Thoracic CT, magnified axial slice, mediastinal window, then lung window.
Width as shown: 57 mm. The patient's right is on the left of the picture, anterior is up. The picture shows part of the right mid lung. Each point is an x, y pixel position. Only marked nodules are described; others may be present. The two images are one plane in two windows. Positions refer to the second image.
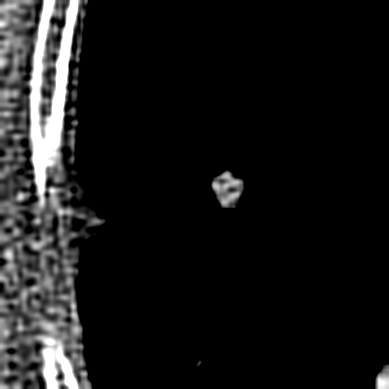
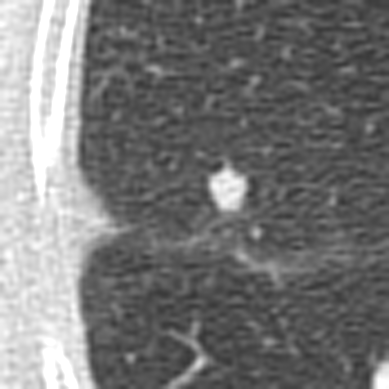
A solid nodule is seen in the mid zone of the right lung, surrounded by aerated lung; it measures about 0.7 x 0.6 cm on this slice. It is dense throughout, with no ground-glass part. Location on the image: (229, 189).